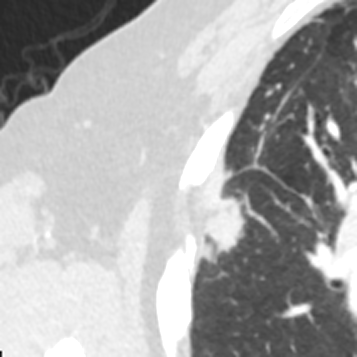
CT of the chest, magnified axial slice, lung window.
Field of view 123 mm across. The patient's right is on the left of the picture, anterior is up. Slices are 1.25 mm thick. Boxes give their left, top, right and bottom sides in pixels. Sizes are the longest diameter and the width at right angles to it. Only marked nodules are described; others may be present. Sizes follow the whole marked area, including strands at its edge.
- Findings: This slice shows a solid mass of about 39 x 15 mm in the lung.
- Position: left=202, top=149, right=245, bottom=262.